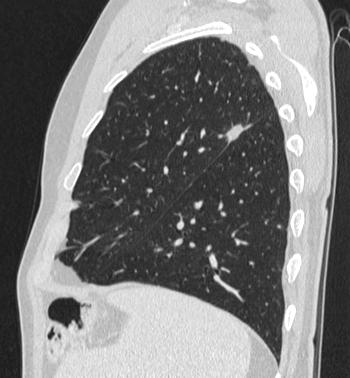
CT of the lungs, contrast-enhanced, sagittal reformat, lung window.
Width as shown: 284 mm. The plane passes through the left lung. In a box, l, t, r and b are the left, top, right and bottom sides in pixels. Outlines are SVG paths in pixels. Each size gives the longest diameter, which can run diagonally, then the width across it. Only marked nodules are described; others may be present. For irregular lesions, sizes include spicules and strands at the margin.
- Findings: This plane shows at least two nodules. (1) Solid lung nodule, 9 x 7 mm, in the left mid zone, anteriorly, within l=72, t=199, r=79, b=209. (2) 24 x 11 mm irregular nodule or cluster of touching nodules in the left lung, posteriorly, outline M252 124H246L245 126L242 125L232 126L230 130L226 132V135L228 136L227 139L228 140H235L241 131L246 130Z.
- Impression: Multiple pulmonary nodules, up to 24 mm here.